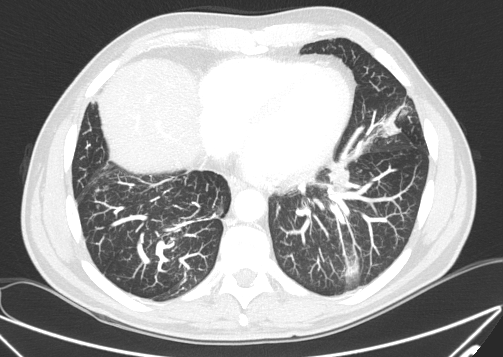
Chest CT, axial maximum intensity projection, 8 mm slab, lung window (level -550, width 1400 HU).
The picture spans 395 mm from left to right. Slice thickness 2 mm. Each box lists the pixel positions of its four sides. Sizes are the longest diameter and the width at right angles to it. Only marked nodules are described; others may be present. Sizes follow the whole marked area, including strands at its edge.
This projection shows a solid lung mass of about 38 by 30 mm in the left lower lung. Position: left=326, top=155, right=357, bottom=201.